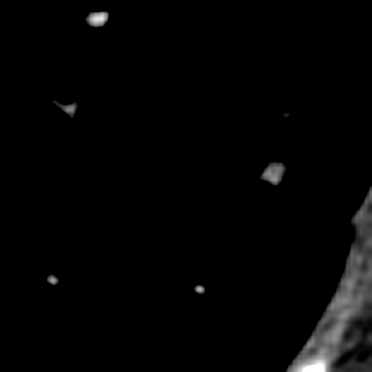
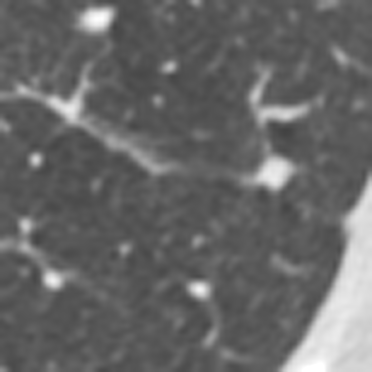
CT of the chest, multiplanar views of a nodule.
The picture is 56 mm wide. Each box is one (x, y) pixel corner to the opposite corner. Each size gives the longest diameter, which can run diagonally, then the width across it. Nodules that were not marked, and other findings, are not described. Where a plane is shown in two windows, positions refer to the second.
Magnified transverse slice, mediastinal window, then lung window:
A nodule is seen in the lung, close to the pleura; it measures about 0.6 x 0.5 cm on this slice. Location on the image: (256, 159) to (296, 197).
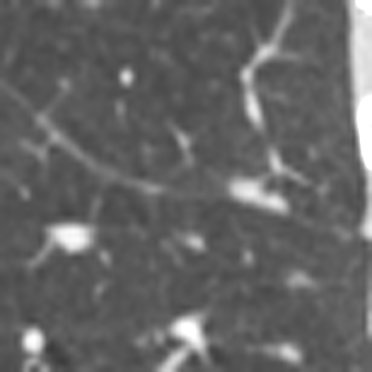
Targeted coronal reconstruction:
An irregular nodule or cluster of touching nodules is seen in the lung; it measures about 1.0 x 0.4 cm on this plane. Location on the image: (232, 180) to (293, 218).
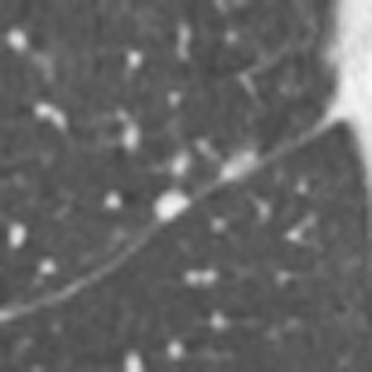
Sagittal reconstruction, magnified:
There is a nodule in the lung, measuring about 0.6 x 0.4 cm. Its bounding box is (158, 193) to (192, 218).
Impression: Nodule in the lung, up to 1.0 cm on these images.